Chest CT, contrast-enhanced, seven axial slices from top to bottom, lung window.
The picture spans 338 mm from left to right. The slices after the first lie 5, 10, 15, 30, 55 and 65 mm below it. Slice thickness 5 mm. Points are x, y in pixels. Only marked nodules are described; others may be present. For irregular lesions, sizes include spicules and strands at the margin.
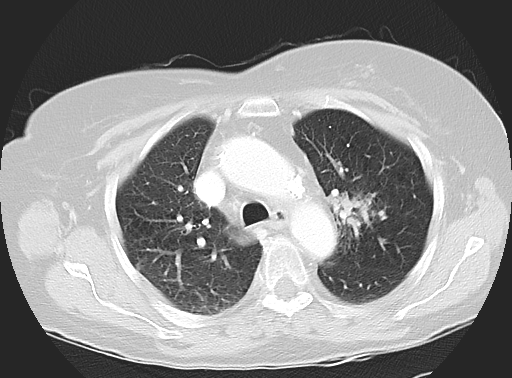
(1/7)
Solid mass in the left lung, about 2.6 x 2.1 cm. It lies at (348, 205).
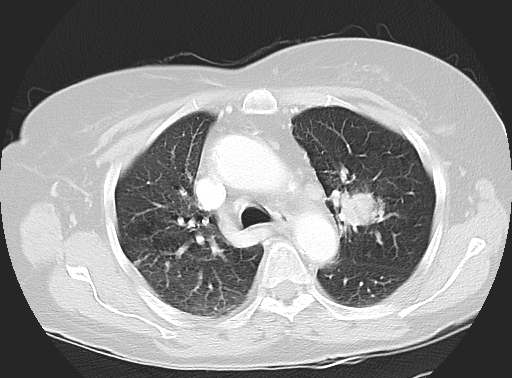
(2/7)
A solid mass is seen in the left lung; it measures about 3.1 x 2.5 cm on this slice. It is of uniform soft-tissue density and hides the vessels within it. Position: (361, 209).
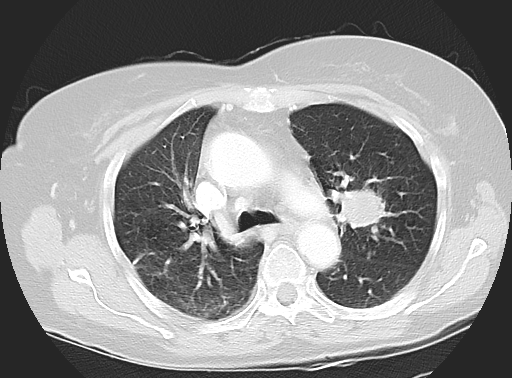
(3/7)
A solid mass is seen in the left lung; it measures about 3.1 x 2.6 cm on this slice. Position: (362, 208).
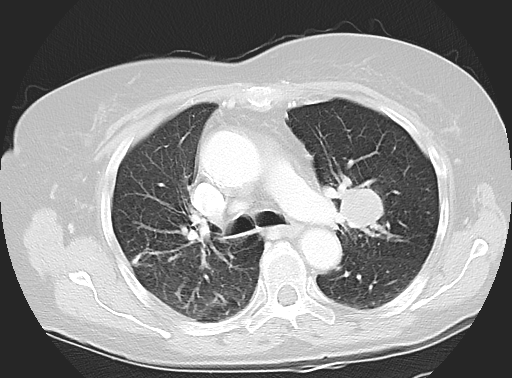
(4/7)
There is a solid mass in the left lung, measuring about 2.9 x 2.7 cm. Location on the image: (361, 208).
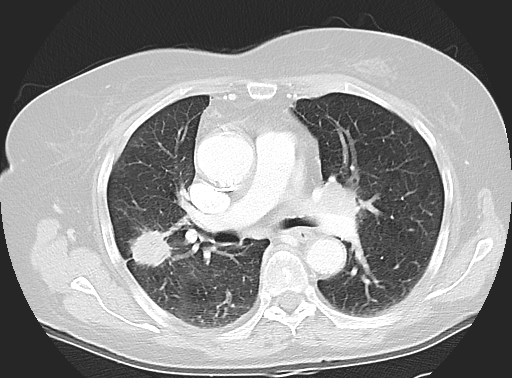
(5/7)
There are two pulmonary nodules on this slice. (1) Solid mass, 2.5 x 2.3 cm, in the right mid zone, subpleural, at (149, 250). (2) Solid mass, 2.7 x 2.2 cm, in the left lung, at (338, 199).
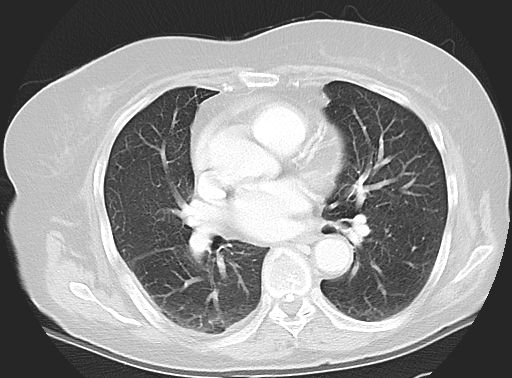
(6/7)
No nodule is marked on this slice.
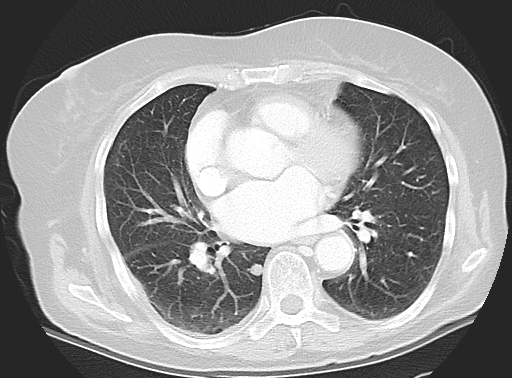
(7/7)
This slice shows a rounded solid nodule of about 0.9 x 0.8 cm in the right lung, posteriorly. It lies at (256, 270).
Summary: These slices show three lesions in both lungs.